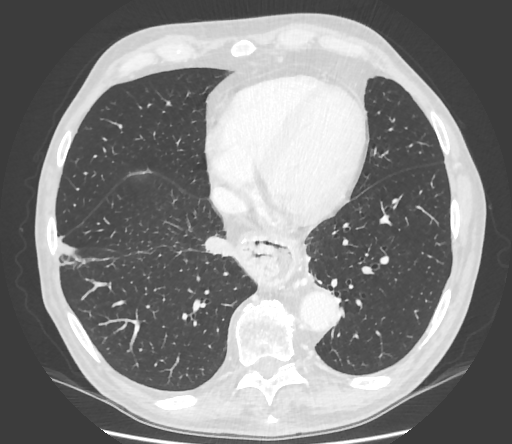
Thoracic CT, contrast-enhanced, axial image, lung window settings.
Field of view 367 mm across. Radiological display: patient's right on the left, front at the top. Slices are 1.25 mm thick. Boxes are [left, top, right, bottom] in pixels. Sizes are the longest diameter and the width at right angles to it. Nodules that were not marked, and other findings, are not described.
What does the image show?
A solid lung nodule is seen in the right lower lobe; it measures about 2.6 x 1.5 cm on this slice.
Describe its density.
It is dense throughout, with no ground-glass part.
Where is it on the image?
Its bounding box is [202, 234, 236, 257].